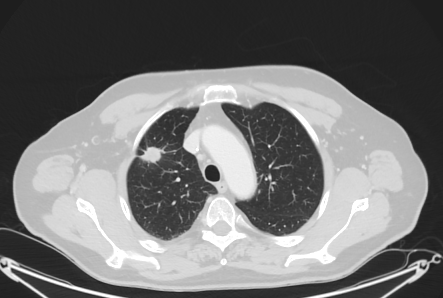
CT of the chest, an overview slice, then enlarged views.
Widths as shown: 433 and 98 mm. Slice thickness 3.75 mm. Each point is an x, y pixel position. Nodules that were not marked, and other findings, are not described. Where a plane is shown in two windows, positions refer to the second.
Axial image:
This slice shows a solid pulmonary nodule of about 19 by 14 mm in the right upper lobe, subpleural. Location on the image: (152, 154).
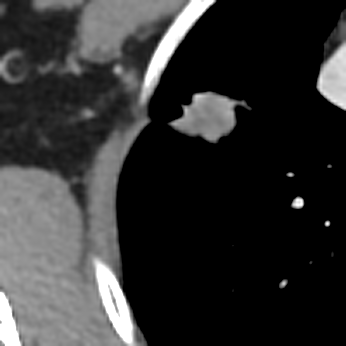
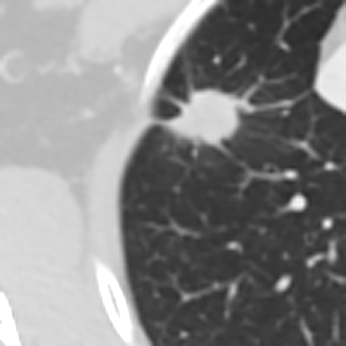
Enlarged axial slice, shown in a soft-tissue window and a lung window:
About 19 by 14 mm here. On the soft-tissue window it remains visible, about 50 HU.
Impression: Solid pulmonary nodule in the right upper lobe, up to 19 mm on these images.